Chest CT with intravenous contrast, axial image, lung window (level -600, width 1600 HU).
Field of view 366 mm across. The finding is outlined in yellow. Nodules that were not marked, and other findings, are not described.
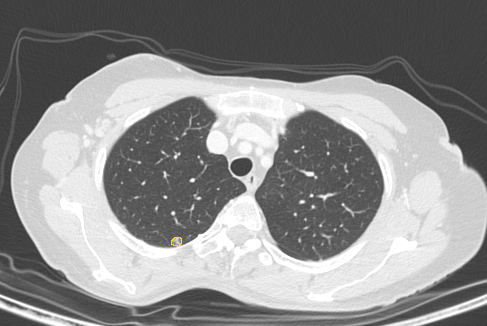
On this image: This slice shows a pulmonary nodule of about 7 x 5 mm in the right upper lung, posterior, in contact with the chest wall pleura.